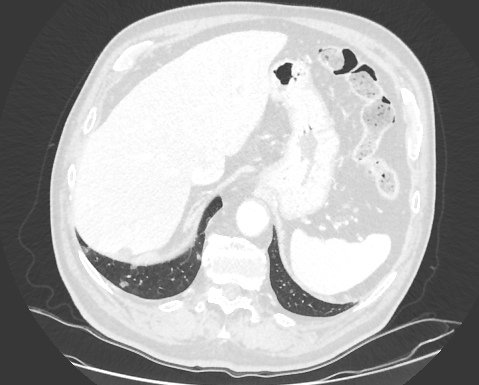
CT of the lungs with intravenous contrast, axial image, lung window.
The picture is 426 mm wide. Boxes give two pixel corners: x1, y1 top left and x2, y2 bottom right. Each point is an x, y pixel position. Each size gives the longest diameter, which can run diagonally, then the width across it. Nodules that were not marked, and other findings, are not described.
Description: Four nodules are seen on this slice. (1) 8 x 6 mm pulmonary nodule in the right basal lung, posterior, in contact with the chest wall pleura, within x1=120 y1=282 x2=128 y2=288. (2) 6 x 4 mm pulmonary nodule in the basal zone of the right lung, within x1=131 y1=266 x2=137 y2=269. (3) 5 mm pulmonary nodule in the right basal lung, at (198, 256). (4) Pulmonary nodule, 3 mm, in the basal zone of the left lung, at (291, 290).
Impression: Four pulmonary nodules in both lungs, the largest 8 mm on this slice.